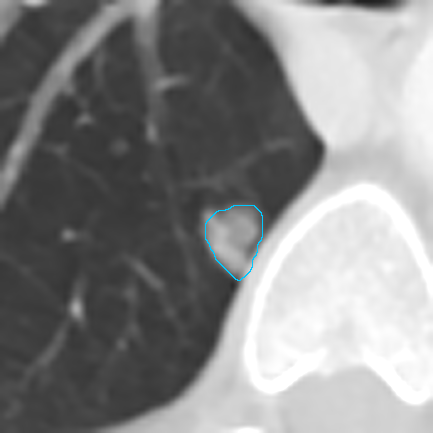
Chest CT, targeted axial image, lung window (level -450, width 1500 HU).
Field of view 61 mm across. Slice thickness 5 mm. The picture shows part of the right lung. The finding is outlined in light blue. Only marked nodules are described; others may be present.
Description: Ovoid solid nodule in the right lung, about 1.0 x 0.8 cm.